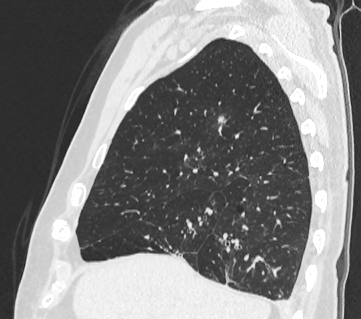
CT of the lungs, non-contrast, sagittal reconstruction, lung window (level -550, width 1400 HU).
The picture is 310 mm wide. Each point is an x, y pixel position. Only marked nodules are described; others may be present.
Solid nodule in the upper zone, about 6 mm. It lies at (221, 119).